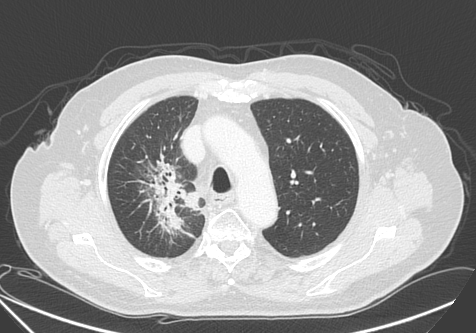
CT of the lungs, contrast-enhanced, axial image through the upper lungs, lung window (level -600, width 1600 HU).
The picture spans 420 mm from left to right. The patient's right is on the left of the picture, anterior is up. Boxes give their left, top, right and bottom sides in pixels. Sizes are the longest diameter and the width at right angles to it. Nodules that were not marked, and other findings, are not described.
FINDINGS: Solid pulmonary nodule in the upper zone of the right lung, about 16 by 12 mm. Position: left=186, top=192, right=198, bottom=208.